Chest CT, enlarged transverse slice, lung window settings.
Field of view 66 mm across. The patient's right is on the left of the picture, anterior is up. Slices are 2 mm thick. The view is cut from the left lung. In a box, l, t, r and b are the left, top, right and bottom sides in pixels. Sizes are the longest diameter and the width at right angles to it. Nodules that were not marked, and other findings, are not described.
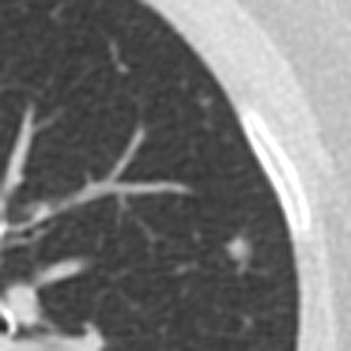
- Findings: A pulmonary nodule is seen in the left lung; it measures about 4 mm on this slice.
- Position: It lies within l=230, t=242, r=248, b=259.